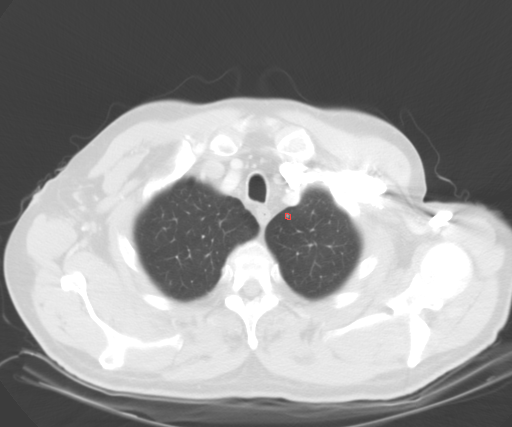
CT of the chest, contrast-enhanced, axial image, lung window settings.
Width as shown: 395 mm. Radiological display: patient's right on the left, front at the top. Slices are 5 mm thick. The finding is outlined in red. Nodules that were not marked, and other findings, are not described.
FINDINGS: There is a lung nodule in the left upper lung, measuring about 0.4 x 0.3 cm.
IMPRESSION: 0.4 cm lung nodule in the left upper zone.